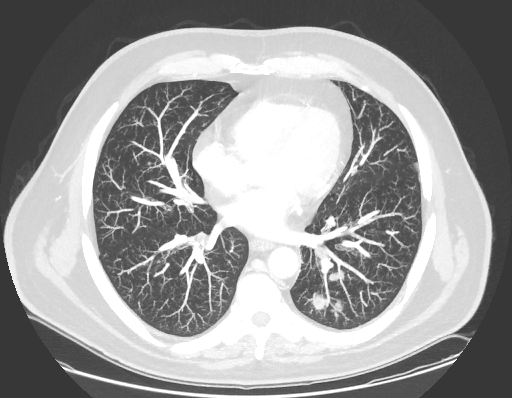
Thoracic CT, axial maximum intensity projection, 11 mm slab, lung window.
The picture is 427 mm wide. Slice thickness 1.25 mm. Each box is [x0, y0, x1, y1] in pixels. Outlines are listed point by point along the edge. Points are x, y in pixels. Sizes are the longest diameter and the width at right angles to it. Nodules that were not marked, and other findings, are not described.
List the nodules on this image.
There are six pulmonary nodules on this projection. (1) 18 by 16 mm solid lung nodule in the left lung, posteriorly, outline 316,292 311,299 312,307 313,308 314,307 319,312 321,310 327,310 325,309 325,306 329,302 329,298 325,297 322,294 320,295 319,292. (2) 5 by 3 mm lung nodule in the left lung, posterior, at (332, 310). (3) 4 mm lung nodule in the left lung, posterior, at (336, 315). (4) Solid lung nodule, 15 by 9 mm, in the left lower lobe, posterior, outline 344,272 342,269 339,270 335,273 331,274 328,277 328,279 331,282 343,280. (5) Solid lung nodule, 11 by 7 mm, in the left lower lobe, posteriorly, within [335, 299, 342, 311]. (6) 9 by 5 mm solid lung nodule in the left lower lung, within [350, 167, 357, 176].